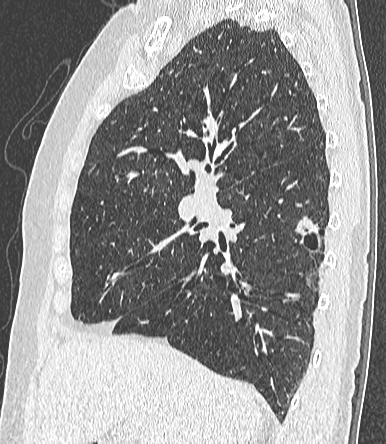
CT of the chest, sagittal reformatted image, lung window (level -600, width 1600 HU).
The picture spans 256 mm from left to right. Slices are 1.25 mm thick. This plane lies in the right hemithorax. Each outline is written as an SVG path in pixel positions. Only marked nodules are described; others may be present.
FINDINGS: This plane shows a solid pulmonary nodule of about 1.6 x 1.2 cm in the right lung, posteriorly. Its edge follows M296 226L298 234H309L310 232H313L320 228V226L312 224L311 220H309L308 218H302L301 223Z.